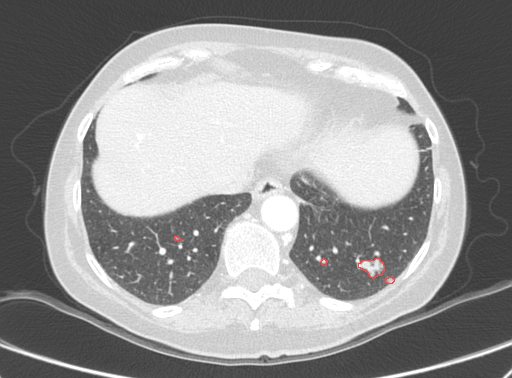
Chest CT with intravenous contrast, axial slice, lung window.
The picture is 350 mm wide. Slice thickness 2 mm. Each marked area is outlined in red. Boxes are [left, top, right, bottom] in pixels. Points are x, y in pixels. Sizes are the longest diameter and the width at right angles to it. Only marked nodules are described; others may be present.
This slice shows four pulmonary nodules. (1) Nodule, 4 by 2 mm, in the lower zone of the right lung, at (175, 237). (2) 3 mm nodule in the left lower lung, posterior, away from the chest wall, at (323, 262). (3) Solid nodule, 17 by 13 mm, in the left lower lobe, posterior, close to the pleura, within [359, 259, 383, 277]. (4) Nodule, 5 by 3 mm, in the lower zone of the left lung, posteriorly, within [386, 278, 393, 282].